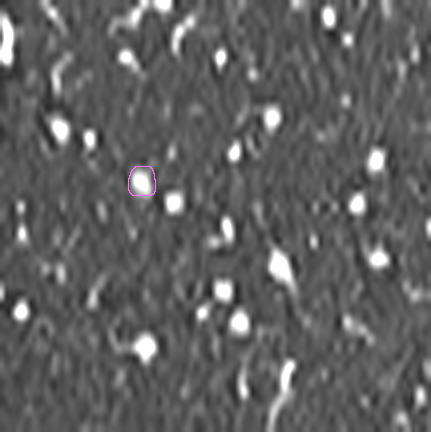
CT of the chest, sagittal reconstruction, magnified, lung window settings.
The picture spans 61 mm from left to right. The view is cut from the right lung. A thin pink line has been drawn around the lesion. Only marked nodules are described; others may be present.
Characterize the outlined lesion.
There is a lung nodule in the right lung, measuring about 4 mm.